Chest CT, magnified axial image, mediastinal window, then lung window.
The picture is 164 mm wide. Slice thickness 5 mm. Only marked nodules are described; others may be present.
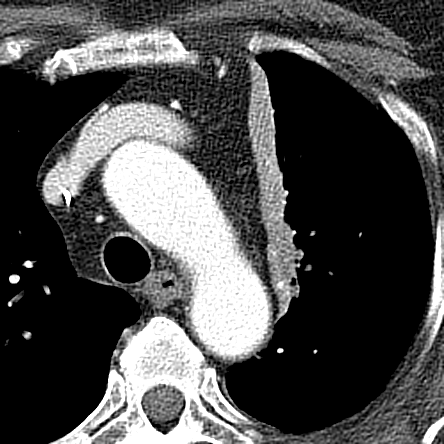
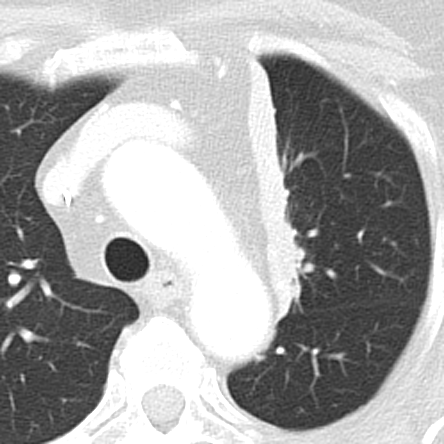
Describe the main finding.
There is an elongated, band-like lesion in the lung, against the mediastinum or hilum, measuring about 96 by 14 mm.
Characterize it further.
It is of uniform soft-tissue density and hides the vessels within it. It is of soft-tissue attenuation, about 60 HU.